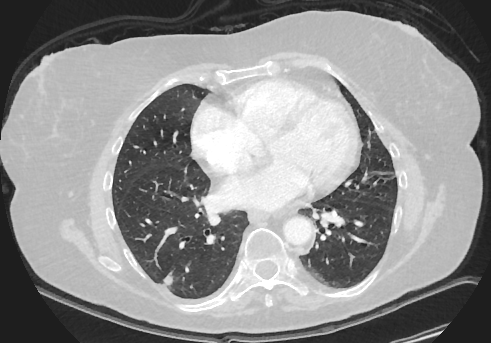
Thoracic CT with intravenous contrast, whole-chest slice followed by magnified views.
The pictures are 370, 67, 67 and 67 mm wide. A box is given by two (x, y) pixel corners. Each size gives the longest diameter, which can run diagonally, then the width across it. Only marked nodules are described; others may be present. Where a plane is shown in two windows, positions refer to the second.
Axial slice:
Round solid nodule in the lower zone of the right lung, posteriorly, in contact with the chest wall pleura, about 8 mm. Location on the image: (164, 276)-(173, 285).
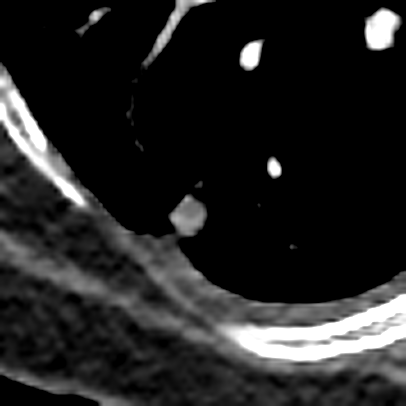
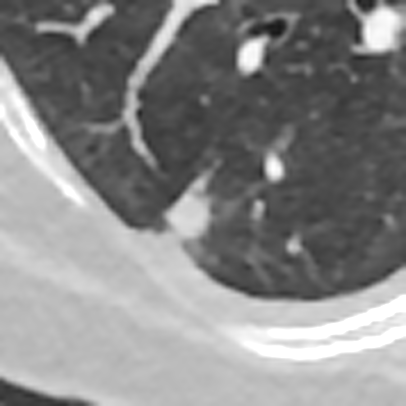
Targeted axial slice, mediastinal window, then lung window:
This slice shows a solid nodule of about 8 mm in the right lower zone, in contact with the chest wall pleura. Position: (169, 196)-(213, 241).
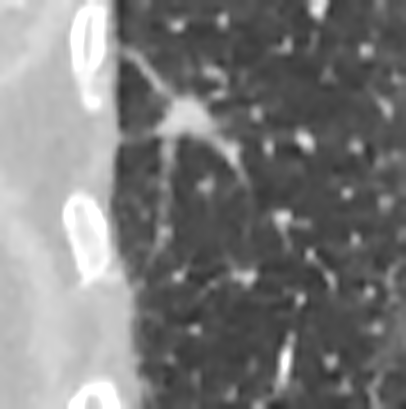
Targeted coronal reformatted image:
Solid nodule in the right lower lung, about 7 mm. Its bounding box is (170, 98)-(211, 128).
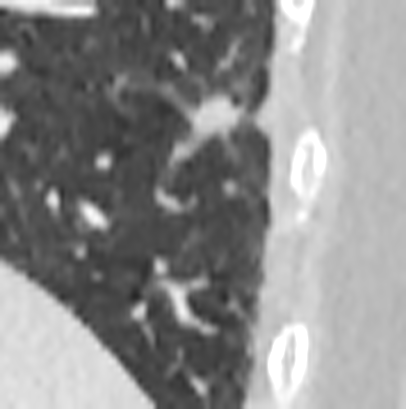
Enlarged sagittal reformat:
A solid nodule is seen in the lower zone of the right lung; it measures about 7 mm on this plane. It lies within (199, 98)-(240, 128).
Conclusion: Solid nodule in the right lower lung. It measures 8 mm on its widest slice and 5 mm from top to bottom, volume about 170 mm³.